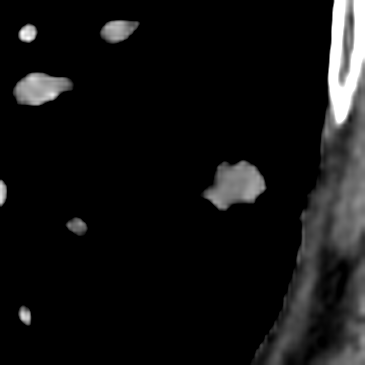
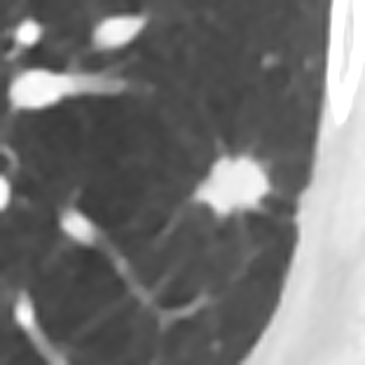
Thoracic CT, multiplanar views of a nodule.
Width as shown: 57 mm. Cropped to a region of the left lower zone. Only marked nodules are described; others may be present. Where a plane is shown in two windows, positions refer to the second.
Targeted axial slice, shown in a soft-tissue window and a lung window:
This slice shows a solid nodule of about 12 x 10 mm in the lower zone of the left lung, peripheral. It lies about 4 mm from the chest wall pleura.
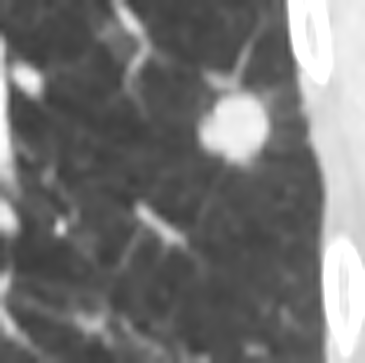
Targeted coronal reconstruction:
It measures about 13 x 11 mm on this plane.
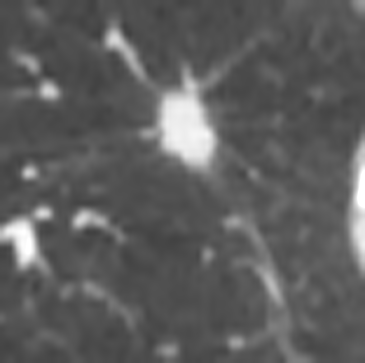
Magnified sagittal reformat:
About 14 x 10 mm here.
Conclusion: Solid nodule in the left lower lung. It measures 12 x 10 mm on its widest slice and 12 mm from top to bottom, volume about 760 mm³.